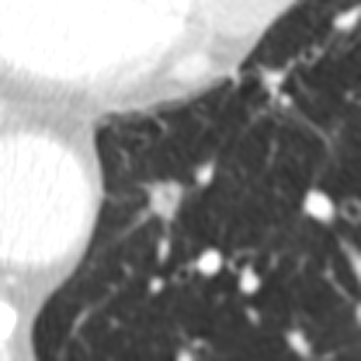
Chest CT, axial slice, magnified, lung window.
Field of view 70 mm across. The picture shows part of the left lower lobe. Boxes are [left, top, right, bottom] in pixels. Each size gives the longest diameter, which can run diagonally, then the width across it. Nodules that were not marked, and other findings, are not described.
- Findings: A solid nodule is seen in the left lower lobe; it measures about 7 x 5 mm on this slice.
- Position: [153, 187, 179, 218].